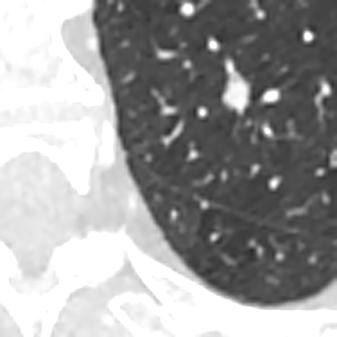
Chest CT, targeted axial slice, lung window.
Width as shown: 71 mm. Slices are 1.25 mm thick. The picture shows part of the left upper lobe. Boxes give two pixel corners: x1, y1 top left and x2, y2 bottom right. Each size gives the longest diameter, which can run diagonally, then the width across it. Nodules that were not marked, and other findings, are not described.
Description: Solid nodule in the left upper lobe, surrounded by aerated lung, about 0.9 x 0.6 cm. It is dense throughout, with no ground-glass part. Location on the image: x1=224 y1=72 x2=250 y2=113.
Summary: 0.9 cm solid nodule in the left upper lobe.